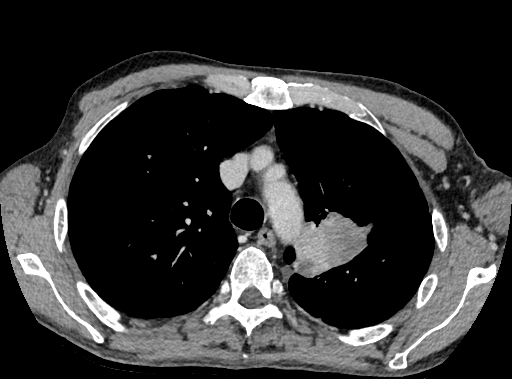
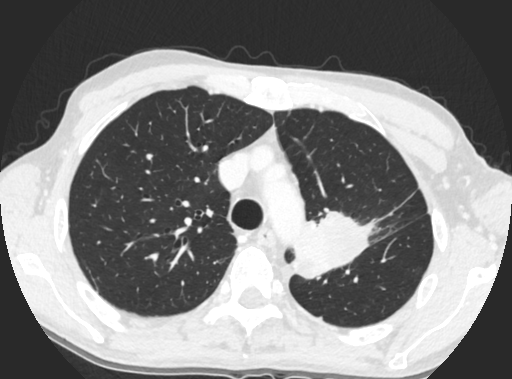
Thoracic CT, axial image through the upper lungs, shown in a soft-tissue window and a lung window.
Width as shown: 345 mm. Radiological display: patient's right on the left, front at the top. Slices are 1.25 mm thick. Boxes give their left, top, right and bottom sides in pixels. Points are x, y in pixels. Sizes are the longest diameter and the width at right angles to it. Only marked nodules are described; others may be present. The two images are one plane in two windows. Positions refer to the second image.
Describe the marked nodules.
Two lesions are seen on this slice. (1) Nodule, 3 mm, in the right upper zone, at (149, 156). (2) 65 by 40 mm solid lung mass in the left upper lobe, abutting the mediastinal or hilar structures, within left=292, top=212, right=375, bottom=278.